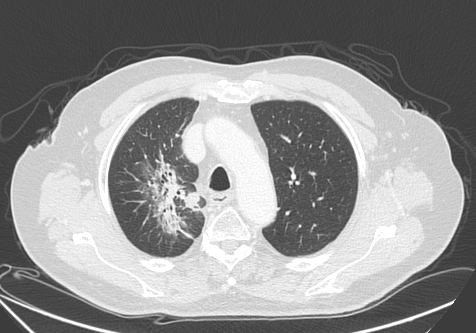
CT of the lungs with intravenous contrast, axial slice at the level of the upper lung zones, lung window settings.
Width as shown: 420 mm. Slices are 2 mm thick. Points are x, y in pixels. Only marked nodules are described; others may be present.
FINDINGS: There is a solid lung nodule in the right upper lobe, measuring about 15 x 10 mm. Location on the image: (192, 200).